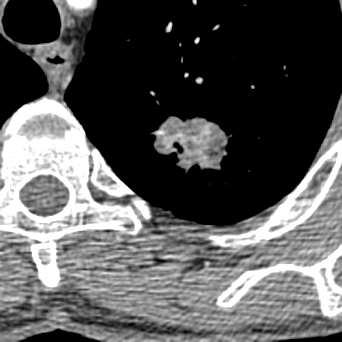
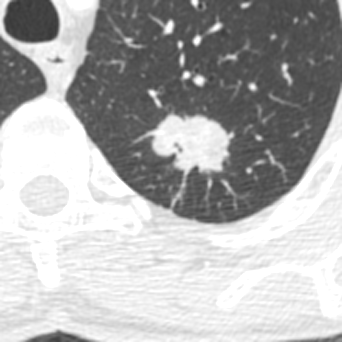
Thoracic CT, targeted axial image, mediastinal window, then lung window.
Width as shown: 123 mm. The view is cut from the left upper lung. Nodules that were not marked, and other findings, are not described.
On this image: A solid lung nodule is seen in the upper zone of the left lung, away from the chest wall; it measures about 26 by 20 mm on this slice. On the soft-tissue window it remains visible, about 60 HU.
Conclusion: Solid lung nodule in the upper zone of the left lung, 26 mm.